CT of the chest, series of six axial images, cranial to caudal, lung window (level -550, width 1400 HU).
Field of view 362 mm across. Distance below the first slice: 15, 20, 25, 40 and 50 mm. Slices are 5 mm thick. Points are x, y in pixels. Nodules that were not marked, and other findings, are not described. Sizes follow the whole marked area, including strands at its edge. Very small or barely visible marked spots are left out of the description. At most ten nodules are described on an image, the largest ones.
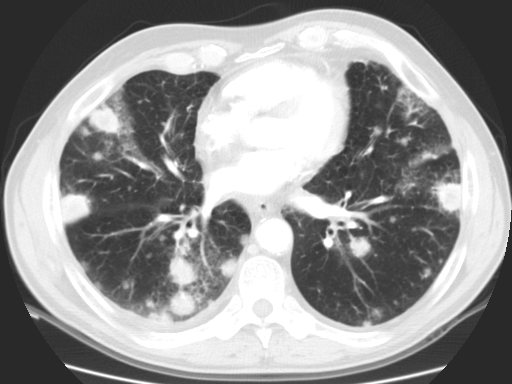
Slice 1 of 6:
Numerous pulmonary lesions are seen on this slice. (1) Lung nodule, 24 x 24 mm, in the right lung, in contact with the chest wall pleura, at (74, 208). (2) Lung nodule, 8 mm, in the right lower lung, posterior, in contact with the chest wall pleura, at (86, 266). (3) 7 mm lung nodule in the right lung, surrounded by aerated lung, at (97, 158). (4) 25 x 18 mm lung nodule in the right lung, anteriorly, at (106, 120). (5) 35 x 24 mm group of merging nodules or irregular mass in the right lung, posteriorly, at (183, 304). (6) 23 x 20 mm solid lung nodule in the right lung, posterior, at (181, 270). (7) 17 x 16 mm lung nodule in the lower zone of the left lung, at (359, 247). (8) Lung nodule, 7 mm, in the left lung, posterior, at (377, 312). (9) Lung nodule, 8 mm, in the left lung, posterior, subpleural, at (429, 272). (10) Lung nodule, 24 x 20 mm, in the left lung, against the costal pleura, at (448, 195).
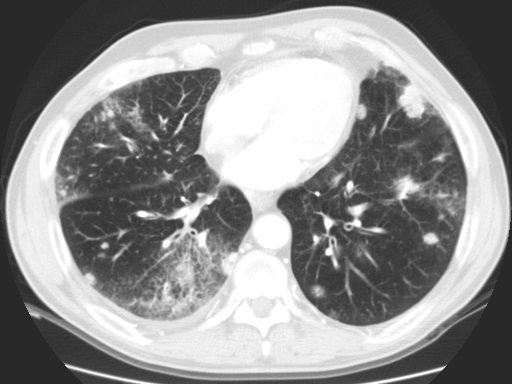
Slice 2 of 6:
At least 11 nodules are seen on this slice. (1) Lung nodule, 10 x 6 mm, in the lower zone of the right lung, posteriorly, against the costal pleura, at (90, 277). (2) Lung nodule, 5 mm, in the right lower zone, posterior, surrounded by aerated lung, at (106, 245). (3) Lung nodule, 5 mm, in the right lower zone, anterior, surrounded by aerated lung, at (112, 126). (4) 16 x 16 mm solid lung nodule in the right lung, posterior, at (186, 275). (5) 16 x 7 mm lung nodule in the lower zone of the right lung, posteriorly, at (229, 263). (6) 9 mm lung nodule in the lower zone of the left lung, posteriorly, at (318, 291). (7) 11 x 7 mm lung nodule in the left lower zone, anterior, at (363, 113). (8) Lung nodule, 17 x 12 mm, in the left lower zone, away from the chest wall, at (406, 185). (9) 21 x 19 mm lung nodule in the left lower lung, anteriorly, at (411, 101). (10) Lung nodule, 13 x 10 mm, in the lower zone of the left lung, at (428, 238).
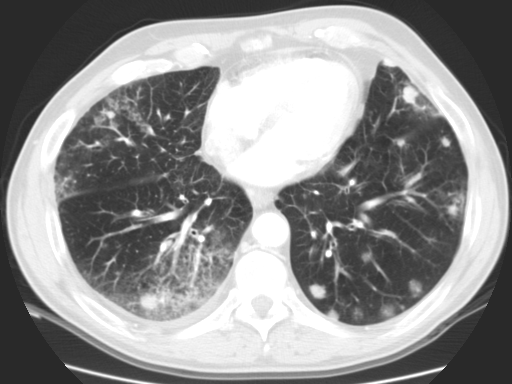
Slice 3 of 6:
This slice shows at least 11 nodules. (1) 15 x 14 mm solid lung nodule in the right lower lobe, posteriorly, at (150, 301). (2) Lung nodule, 4 mm, at (277, 198). (3) Lung nodule, 13 x 10 mm, in the lower zone of the left lung, posterior, at (318, 292). (4) Lung nodule, 7 x 5 mm, in the left lower zone, posteriorly, at (333, 315). (5) Lung nodule, 8 x 6 mm, in the left lower zone, posterior, at (357, 314). (6) Lung nodule, 12 x 10 mm, in the left lower lung, posteriorly, at (388, 312). (7) Lung nodule, 15 x 12 mm, in the lower zone of the left lung, anteriorly, at (409, 95). (8) Lung nodule, 13 x 7 mm, in the left lower lung, posteriorly, subpleural, at (415, 288). (9) 8 x 5 mm lung nodule in the left lower zone, anterior, peripheral, at (446, 142). (10) 18 x 12 mm lung nodule in the lower zone of the left lung, against the costal pleura, at (456, 209).
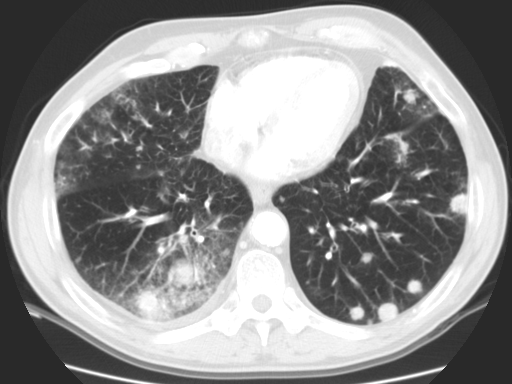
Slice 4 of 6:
This slice shows ten pulmonary nodules. (1) Solid lung nodule, 25 x 18 mm, in the right lower lobe, posteriorly, at (151, 307). (2) Solid lung nodule, 14 x 13 mm, in the right lower lobe, posterior, at (184, 274). (3) 8 mm lung nodule in the left lower zone, posteriorly, at (358, 313). (4) 9 x 7 mm lung nodule in the lower zone of the left lung, posterior, surrounded by aerated lung, at (367, 257). (5) Lung nodule, 15 x 13 mm, in the left lower zone, posterior, against the costal pleura, at (388, 312). (6) 11 x 8 mm lung nodule in the left lower zone, away from the chest wall, at (405, 148). (7) 12 x 9 mm lung nodule in the left lower zone, anterior, at (411, 96). (8) 10 x 10 mm lung nodule in the lower zone of the left lung, posterior, peripheral, at (414, 287). (9) 3 mm lung nodule in the lower zone of the left lung, anteriorly, at (425, 107). (10) Lung nodule, 14 x 12 mm, in the left lower zone, abutting the pleura, at (460, 204).
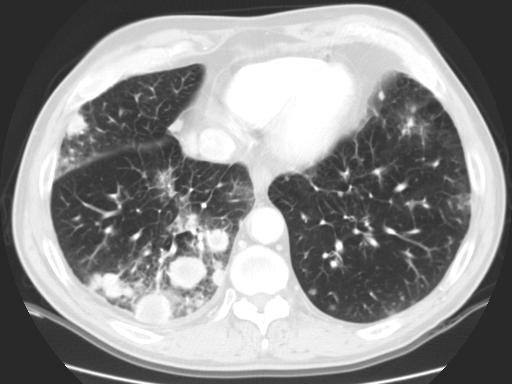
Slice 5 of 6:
At least 11 nodules are seen on this slice. (1) 19 x 12 mm lung nodule in the right lower zone, at (78, 126). (2) 33 x 17 mm group of merging nodules or irregular mass in the right lower zone, posterior, at (112, 288). (3) 27 x 20 mm solid lung nodule in the right lower lobe, posteriorly, at (152, 306). (4) Lung nodule, 16 x 14 mm, in the right lower lung, away from the chest wall, at (165, 180). (5) Solid lung nodule, 28 x 26 mm, in the right lower lobe, posteriorly, at (186, 273). (6) Lung nodule, 8 x 5 mm, in the right lower lung, posteriorly, at (200, 300). (7) 21 x 19 mm lung nodule in the right lower lung, posterior, at (218, 242). (8) 19 x 10 mm lung nodule in the lower zone of the right lung, posterior, at (218, 275). (9) 5 mm lung nodule in the left lower lung, posteriorly, at (311, 290). (10) Lung nodule, 12 x 10 mm, in the left lower zone, at (463, 202).
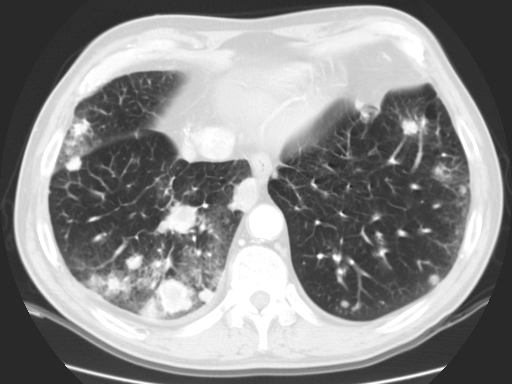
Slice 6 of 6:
Numerous pulmonary lesions are seen on this slice. (1) Lung nodule, 13 x 9 mm, in the lower zone of the right lung, at (79, 129). (2) Lung nodule, 13 x 10 mm, in the right lower lung, posteriorly, at (114, 284). (3) 10 x 8 mm lung nodule in the right lower zone, posteriorly, surrounded by aerated lung, at (133, 263). (4) 37 x 24 mm solid mass in the right lower lobe, posteriorly, at (173, 296). (5) Lung nodule, 30 x 20 mm, in the right lower zone, surrounded by aerated lung, at (181, 219). (6) Lung nodule, 11 x 10 mm, in the lower zone of the right lung, posterior, at (206, 295). (7) 26 x 16 mm lung nodule, at (247, 196). (8) Cluster of touching nodules or irregular nodule, 20 x 18 mm, in the left lower lung, anteriorly, at (410, 127). (9) 11 x 9 mm lung nodule in the left lower lung, posterior, abutting the pleura, at (433, 279). (10) Lung nodule, 15 x 10 mm, in the left lower lung, at (442, 174).
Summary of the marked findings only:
Multiple pulmonary lesions in both lungs.